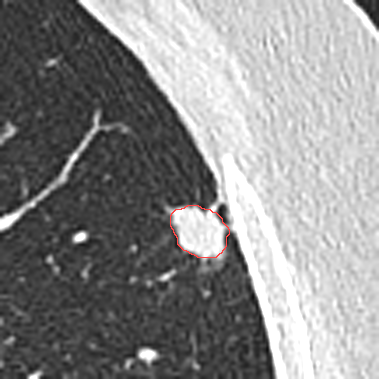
Thoracic CT, enlarged axial slice, lung window.
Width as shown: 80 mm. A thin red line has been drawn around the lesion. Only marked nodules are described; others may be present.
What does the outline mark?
There is a solid nodule in the lung, measuring about 13 by 10 mm.